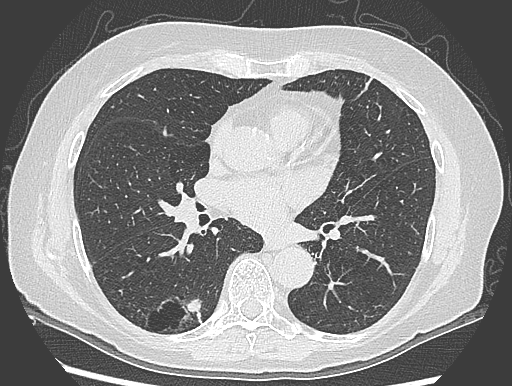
Chest CT, axial image, lung window settings.
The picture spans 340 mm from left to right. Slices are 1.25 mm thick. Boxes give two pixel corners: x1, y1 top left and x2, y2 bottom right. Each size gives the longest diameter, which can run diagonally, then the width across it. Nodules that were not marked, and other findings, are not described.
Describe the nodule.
This slice shows a solid nodule of about 11 by 8 mm in the right lung, posteriorly. This slice passes near its upper edge.
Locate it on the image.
Its bounding box is x1=187 y1=300 x2=200 y2=312.